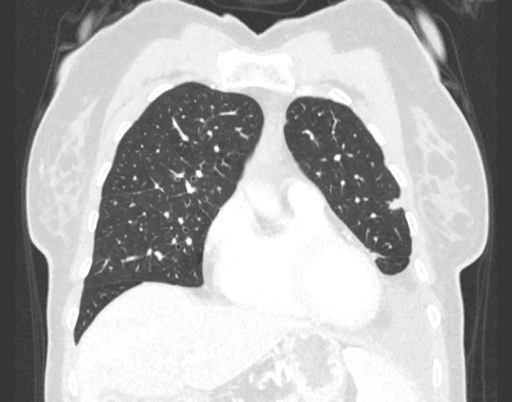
Thoracic CT with intravenous contrast, coronal reformatted image, lung window.
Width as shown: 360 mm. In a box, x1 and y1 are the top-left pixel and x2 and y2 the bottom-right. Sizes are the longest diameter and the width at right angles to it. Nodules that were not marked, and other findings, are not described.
This plane shows a solid nodule of about 10 x 8 mm in the left lung. It is of uniform soft-tissue density and hides the vessels within it. It lies within x1=389 y1=199 x2=400 y2=209.